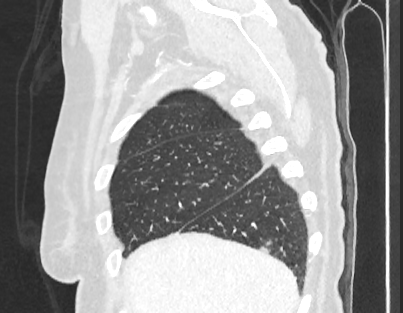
CT of the chest with intravenous contrast, sagittal reformat, lung window settings.
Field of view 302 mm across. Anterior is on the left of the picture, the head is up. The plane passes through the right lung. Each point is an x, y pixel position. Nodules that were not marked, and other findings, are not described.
This plane shows an irregular nodule or cluster of touching nodules of about 11 by 7 mm in the basal zone of the right lung. Position: (268, 243).